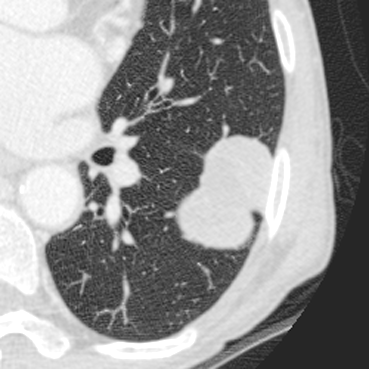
CT of the lungs, transverse slice, magnified, lung window.
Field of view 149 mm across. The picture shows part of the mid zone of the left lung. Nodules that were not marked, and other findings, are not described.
- Findings: This slice shows a solid mass of about 50 x 35 mm in the left mid zone.